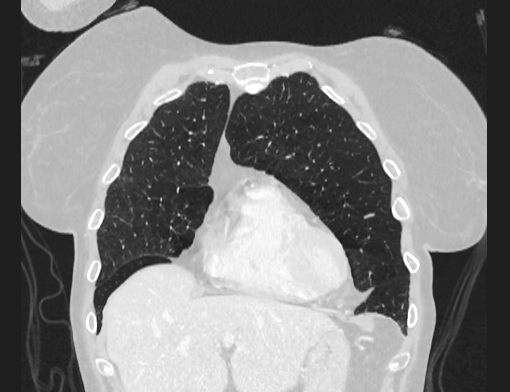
Thoracic CT, contrast-enhanced, coronal reconstruction, lung window.
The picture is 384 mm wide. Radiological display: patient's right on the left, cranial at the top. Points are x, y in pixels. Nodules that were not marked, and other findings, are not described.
This plane shows a nodule of about 0.9 x 0.3 cm in the left lung. It lies at (369, 215).